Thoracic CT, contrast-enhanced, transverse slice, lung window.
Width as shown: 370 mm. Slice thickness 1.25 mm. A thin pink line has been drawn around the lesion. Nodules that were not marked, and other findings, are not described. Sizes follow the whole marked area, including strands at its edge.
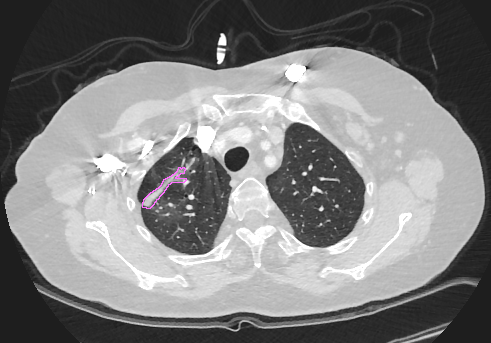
An elongated opacity is seen in the right upper lung; it measures about 4.2 x 1.0 cm on this slice.